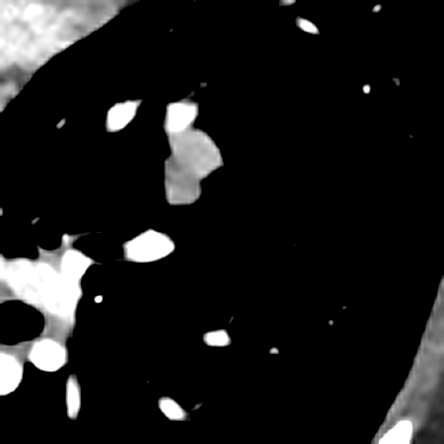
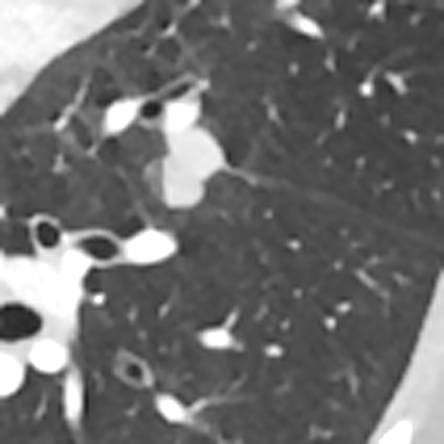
CT of the chest, transverse slice, magnified, mediastinal window, then lung window.
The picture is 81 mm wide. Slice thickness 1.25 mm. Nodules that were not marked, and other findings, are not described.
There is a solid nodule in the lung, surrounded by aerated lung, measuring about 1.6 x 1.2 cm. It is of uniform soft-tissue density and hides the vessels within it. On the soft-tissue window it remains visible, about 60 HU.